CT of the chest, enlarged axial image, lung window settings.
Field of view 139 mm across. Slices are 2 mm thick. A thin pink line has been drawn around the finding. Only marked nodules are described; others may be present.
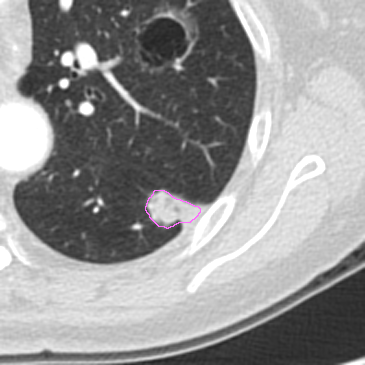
A solid nodule is seen in the lung; it measures about 2.0 x 1.3 cm on this slice.